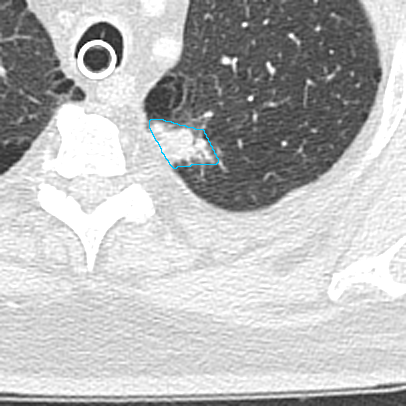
CT of the lungs, magnified axial image, lung window.
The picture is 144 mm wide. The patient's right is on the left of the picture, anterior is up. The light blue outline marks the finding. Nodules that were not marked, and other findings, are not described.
FINDINGS: This slice shows a solid nodule of about 27 x 16 mm in the lung, against the mediastinum or hilum. It is of uniform soft-tissue density and hides the vessels within it.
Impression: 27 mm solid nodule in the lung.